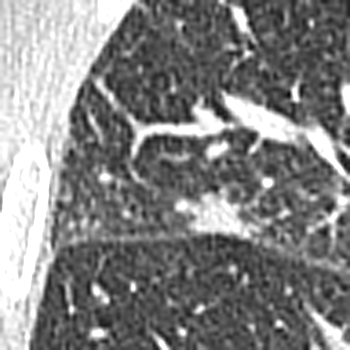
CT of the lungs, enlarged axial slice, lung window.
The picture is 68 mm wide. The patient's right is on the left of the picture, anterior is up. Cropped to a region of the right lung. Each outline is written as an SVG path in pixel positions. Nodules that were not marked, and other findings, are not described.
Description: There is a solid pulmonary nodule in the right lung, away from the chest wall, measuring about 13 by 10 mm. It is dense throughout, with no ground-glass part. Outline: M201 198L193 211L202 232L253 238L250 224L229 202L227 190Z.